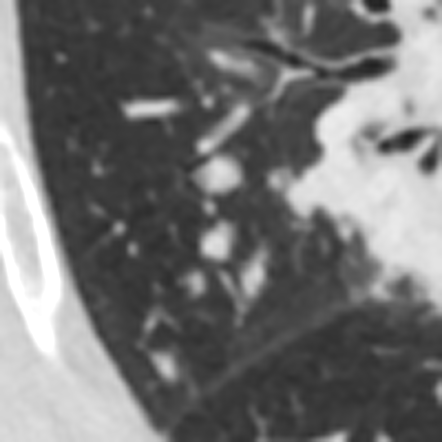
Thoracic CT, axial slice, magnified, lung window settings.
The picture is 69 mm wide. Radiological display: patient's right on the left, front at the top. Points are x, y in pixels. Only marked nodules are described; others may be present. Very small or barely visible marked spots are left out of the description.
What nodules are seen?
At least two nodules are seen on this slice. (1) 0.7 x 0.6 cm solid nodule, away from the chest wall, at (216, 247). (2) Nodule, 0.6 x 0.4 cm, away from the chest wall, at (250, 282).